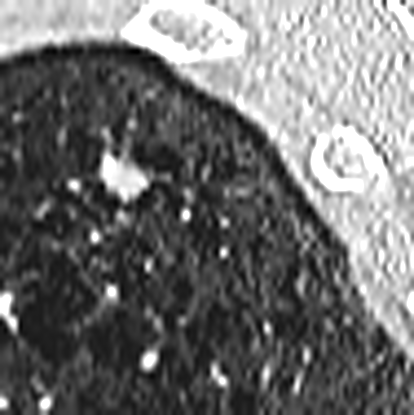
CT of the lungs, targeted sagittal reformatted image, lung window settings.
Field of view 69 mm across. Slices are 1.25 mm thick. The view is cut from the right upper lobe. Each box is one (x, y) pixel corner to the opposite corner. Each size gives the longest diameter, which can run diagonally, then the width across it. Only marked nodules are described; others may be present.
Findings: This plane shows a solid lung nodule of about 0.7 x 0.6 cm in the right upper lobe. It is dense throughout, with no ground-glass part. It lies within (107, 166) to (147, 195).